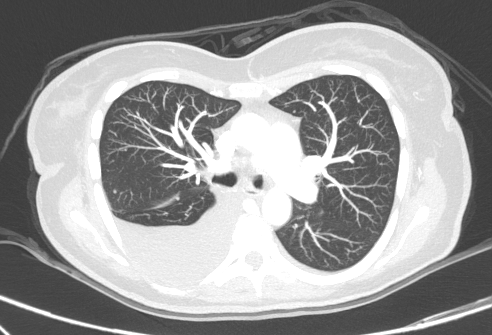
CT of the lungs, contrast-enhanced, axial MIP over 10 mm, lung window.
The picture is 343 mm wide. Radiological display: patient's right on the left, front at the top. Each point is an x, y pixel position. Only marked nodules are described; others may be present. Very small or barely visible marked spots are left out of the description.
- Findings: Lung nodule in the right lung, posterior, about 5 mm.
- Position: (177, 198).
- Impression: Lung nodule in the right lung, 5 mm.